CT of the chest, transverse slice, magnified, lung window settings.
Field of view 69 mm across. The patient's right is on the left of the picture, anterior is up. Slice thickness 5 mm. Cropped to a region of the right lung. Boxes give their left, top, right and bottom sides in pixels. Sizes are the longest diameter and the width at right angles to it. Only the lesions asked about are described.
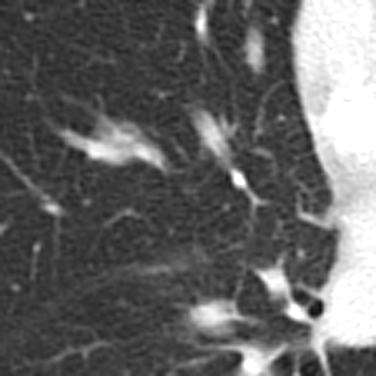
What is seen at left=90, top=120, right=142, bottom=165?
Solid pulmonary nodule in the right lung, away from the chest wall, about 10 by 9 mm.